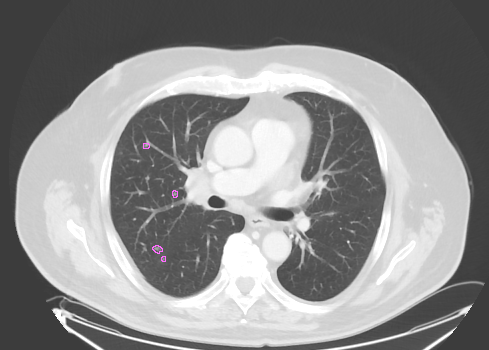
Chest CT, contrast-enhanced, transverse slice, lung window (level -600, width 1600 HU).
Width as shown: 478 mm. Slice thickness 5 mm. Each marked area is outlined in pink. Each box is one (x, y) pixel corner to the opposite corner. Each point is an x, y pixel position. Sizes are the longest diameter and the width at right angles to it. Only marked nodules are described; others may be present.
Description: Four nodules are seen on this slice. (1) 5 mm lung nodule in the right mid zone, anterior, surrounded by aerated lung, at (145, 145). (2) Lung nodule, 8 x 6 mm, in the mid zone of the right lung, posterior, away from the chest wall, within (153, 246) to (161, 252). (3) 4 mm lung nodule in the mid zone of the right lung, posteriorly, away from the chest wall, at (163, 258). (4) Lung nodule, 6 x 4 mm, in the right mid lung, surrounded by aerated lung, at (174, 193).
Conclusion: Four pulmonary nodules in the right lung, the largest 8 mm on this slice.